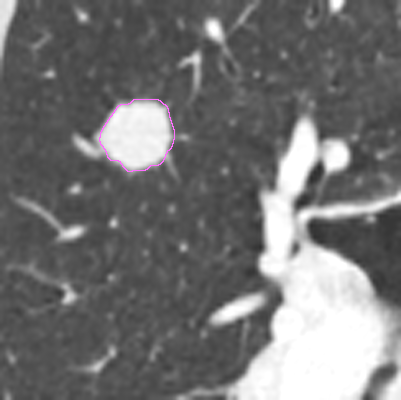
Chest CT, targeted coronal reconstruction, lung window.
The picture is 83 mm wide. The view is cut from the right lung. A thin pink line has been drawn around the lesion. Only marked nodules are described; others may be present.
FINDINGS: A solid lung nodule is seen in the right lung; it measures about 16 by 14 mm on this plane. It is dense throughout, with no ground-glass part.
Impression: Solid lung nodule in the right lung, 16 mm.